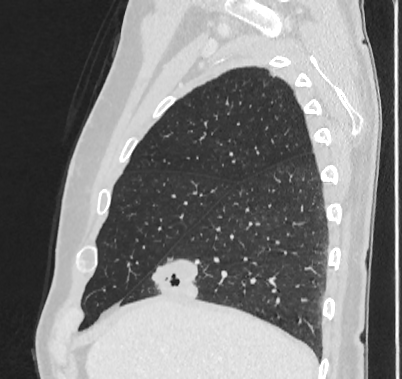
CT of the chest with intravenous contrast, sagittal reformat, lung window (level -450, width 1500 HU).
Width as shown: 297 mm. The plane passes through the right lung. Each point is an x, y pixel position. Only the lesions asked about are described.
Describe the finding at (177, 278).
Solid mass in the right lower zone, about 3.8 x 3.3 cm.